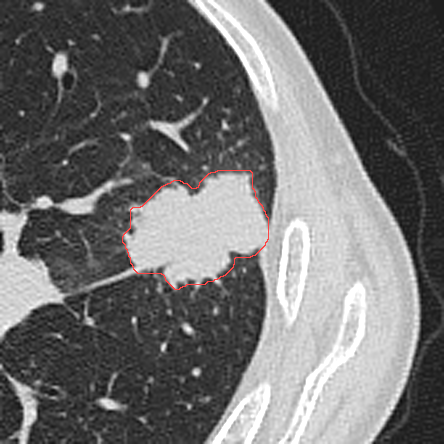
Thoracic CT, targeted axial slice, lung window.
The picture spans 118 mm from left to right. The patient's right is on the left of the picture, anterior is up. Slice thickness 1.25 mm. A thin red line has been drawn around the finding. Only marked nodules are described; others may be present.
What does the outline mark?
A solid mass is seen in the lung; it measures about 4.0 x 3.0 cm on this slice.